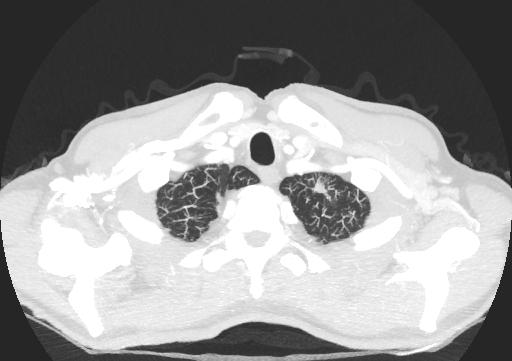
CT of the lungs, 10 mm axial MIP, lung window (level -500, width 1500 HU).
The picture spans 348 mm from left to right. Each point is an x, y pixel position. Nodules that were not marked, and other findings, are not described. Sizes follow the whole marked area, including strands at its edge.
This projection shows two pulmonary nodules. (1) 24 x 13 mm lesion in the right apical lung, at (225, 209). (2) Solid nodule, 13 x 8 mm, in the left apical lung, at (320, 188).